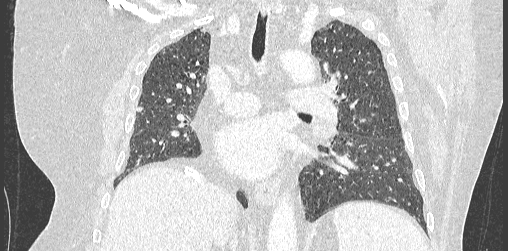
Thoracic CT, coronal reformat, lung window (level -600, width 1600 HU).
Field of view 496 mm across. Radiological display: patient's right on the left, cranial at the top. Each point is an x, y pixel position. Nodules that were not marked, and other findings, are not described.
- Findings: Solid nodule in the right mid lung, about 6 mm.
- Appearance: It is of uniform soft-tissue density and hides the vessels within it.
- Position: It lies at (140, 109).